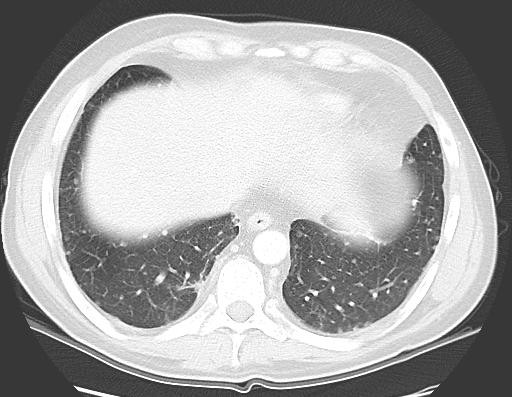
CT of the chest, contrast-enhanced, transverse slice, lung window (level -600, width 1500 HU).
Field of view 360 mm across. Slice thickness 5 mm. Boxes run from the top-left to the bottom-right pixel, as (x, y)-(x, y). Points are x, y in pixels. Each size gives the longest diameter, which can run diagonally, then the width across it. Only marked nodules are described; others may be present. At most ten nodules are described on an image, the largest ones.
Findings: Numerous pulmonary nodules are seen on this slice. (1) Nodule, 5 mm, in the lower zone of the right lung, abutting the pleura, at (69, 253). (2) Nodule, 5 mm, in the right lower lung, at (76, 181). (3) Nodule, 7 x 4 mm, in the lower zone of the right lung, within (119, 241)-(127, 247). (4) 5 mm nodule in the right lower zone, within (142, 233)-(148, 239). (5) 5 mm nodule in the right lower zone, within (161, 230)-(168, 236). (6) Nodule, 7 x 5 mm, in the right lower lung, posterior, within (194, 281)-(202, 290). (7) Nodule, 6 mm, in the left lower zone, within (296, 231)-(303, 236). (8) 5 mm nodule in the left lower zone, posteriorly, abutting the pleura, within (337, 327)-(344, 332). (9) Nodule, 7 x 4 mm, in the lower zone of the left lung, posteriorly, against the costal pleura, within (364, 321)-(371, 328). (10) Nodule, 8 x 5 mm, in the left lower lung, anteriorly, within (404, 158)-(414, 165).
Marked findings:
Multiple pulmonary nodules in both lungs, up to 8 mm here.